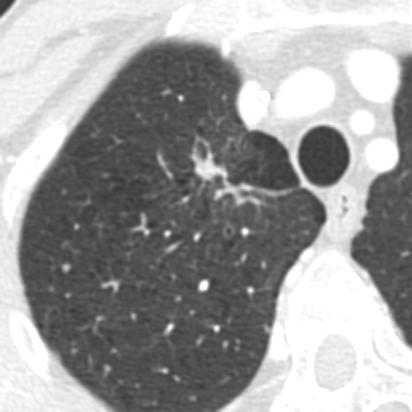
CT of the lungs, series of six enlarged axial images, cranial to caudal, lung window.
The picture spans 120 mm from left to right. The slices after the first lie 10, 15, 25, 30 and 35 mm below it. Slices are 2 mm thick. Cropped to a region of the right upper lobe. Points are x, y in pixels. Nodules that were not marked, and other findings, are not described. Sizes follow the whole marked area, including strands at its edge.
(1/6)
This slice shows a solid pulmonary nodule of about 11 by 9 mm in the right upper lobe.
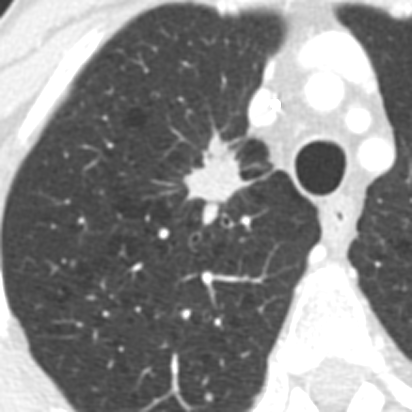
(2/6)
At this level it is about 18 by 16 mm.
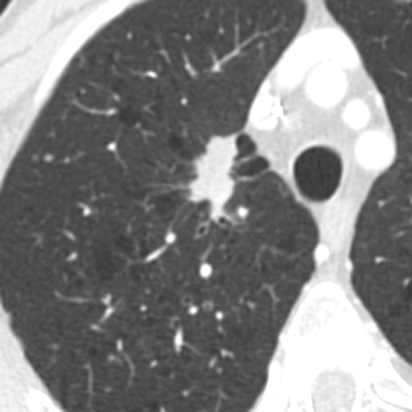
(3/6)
About 24 by 12 mm here. It is dense throughout, with no ground-glass part.
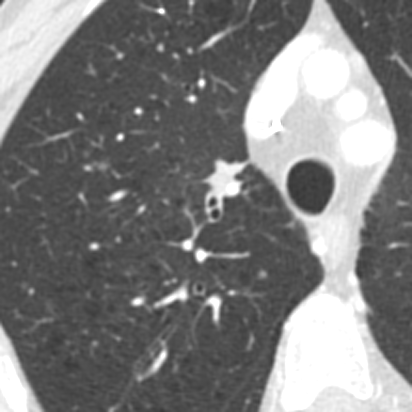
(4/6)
At this level it is about 12 by 7 mm.
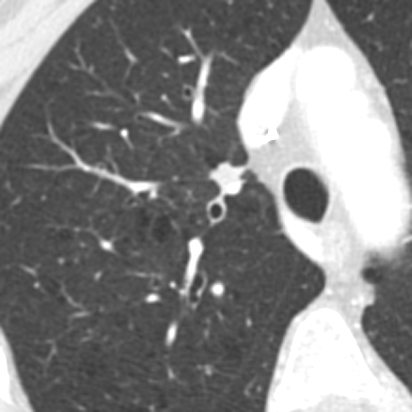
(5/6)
It measures about 10 by 8 mm on this slice. Location on the image: (224, 175).
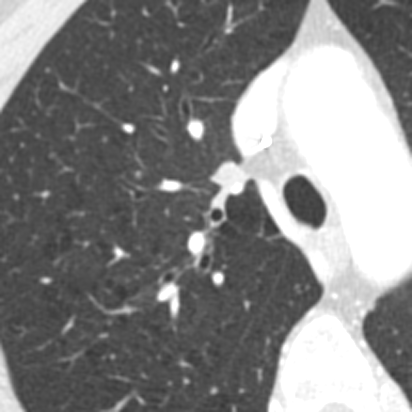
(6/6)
At this level it is about 14 by 10 mm.
Conclusion: Solid pulmonary nodule in the right upper lobe, up to 24 mm on these images.